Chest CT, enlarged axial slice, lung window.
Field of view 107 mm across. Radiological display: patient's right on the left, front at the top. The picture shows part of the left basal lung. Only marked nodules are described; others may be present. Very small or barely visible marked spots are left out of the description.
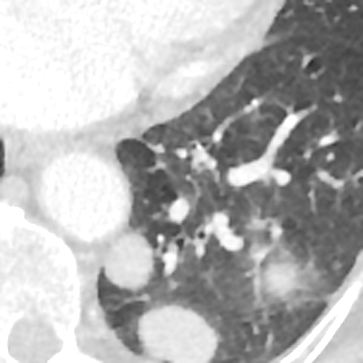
There is a solid nodule in the left basal zone, measuring about 18 x 16 mm.